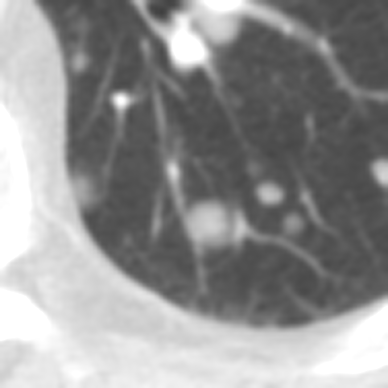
Thoracic CT, enlarged axial slice, lung window.
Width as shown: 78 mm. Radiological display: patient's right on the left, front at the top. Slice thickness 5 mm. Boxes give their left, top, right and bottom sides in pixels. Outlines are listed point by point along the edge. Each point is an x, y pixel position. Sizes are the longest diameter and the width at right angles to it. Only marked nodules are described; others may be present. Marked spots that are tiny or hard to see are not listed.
FINDINGS: This slice shows at least six nodules. (1) Nodule, 6 by 4 mm, outline (89, 43) (84, 53) (70, 61) (76, 73) (84, 73) (94, 62). (2) Nodule, 8 by 6 mm, outline (79, 171) (70, 180) (70, 190) (84, 209) (96, 209) (102, 188) (93, 174). (3) 4 mm nodule, within left=78, top=21, right=97, bottom=36. (4) Solid nodule, 12 by 10 mm, outline (210, 202) (187, 219) (186, 237) (209, 251) (223, 251) (234, 241) (238, 212). (5) Nodule, 7 mm, away from the chest wall, outline (261, 178) (252, 192) (253, 201) (278, 205) (288, 190) (284, 180). (6) Nodule, 5 mm, within left=285, top=211, right=304, bottom=234.
Impression: Multiple pulmonary nodules, up to 12 mm here.